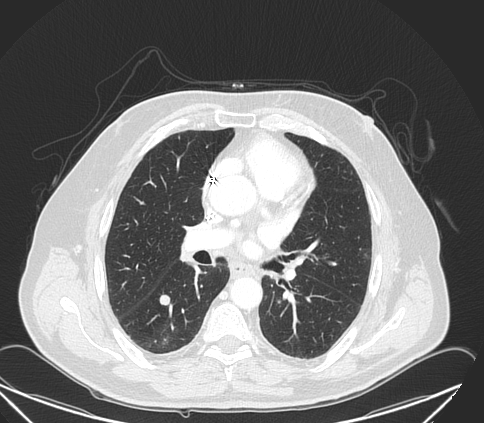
CT of the lungs, whole-chest slice followed by magnified views.
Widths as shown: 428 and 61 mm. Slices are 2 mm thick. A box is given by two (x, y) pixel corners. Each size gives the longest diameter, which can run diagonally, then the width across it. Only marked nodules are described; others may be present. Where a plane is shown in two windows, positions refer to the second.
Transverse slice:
A rounded solid pulmonary nodule is seen in the mid zone of the right lung, posteriorly, away from the chest wall; it measures about 12 by 12 mm on this slice. It lies within (159, 294)-(171, 306).
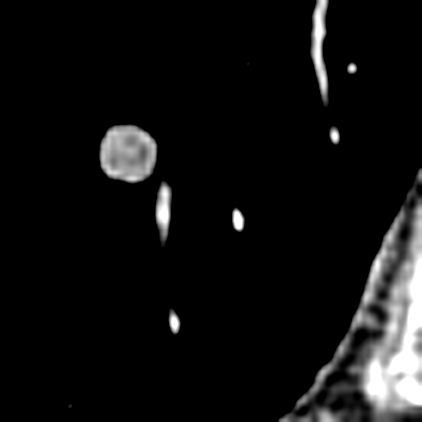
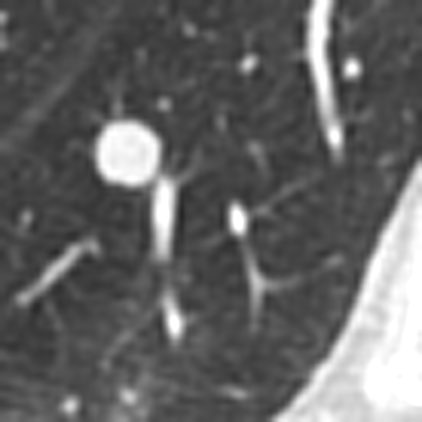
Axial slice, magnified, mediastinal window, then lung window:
There is a solid pulmonary nodule in the right mid lung, away from the chest wall, measuring about 12 by 12 mm. On the soft-tissue window it remains visible, about 40 HU. Position: (92, 117)-(170, 195).
Conclusion: Solid pulmonary nodule in the mid zone of the right lung, up to 12 mm on these images.